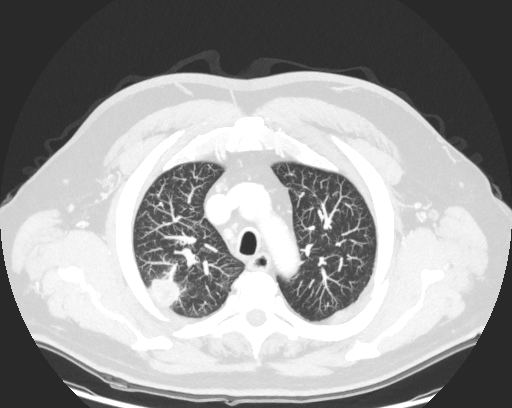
CT of the chest, axial maximum intensity projection, 10 mm slab, lung window (level -550, width 1400 HU).
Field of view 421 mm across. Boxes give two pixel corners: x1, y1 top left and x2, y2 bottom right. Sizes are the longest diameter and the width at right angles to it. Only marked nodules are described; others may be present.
A solid nodule is seen in the upper zone of the right lung, posterior; it measures about 31 by 28 mm on this projection. It lies within x1=146 y1=274 x2=183 y2=307.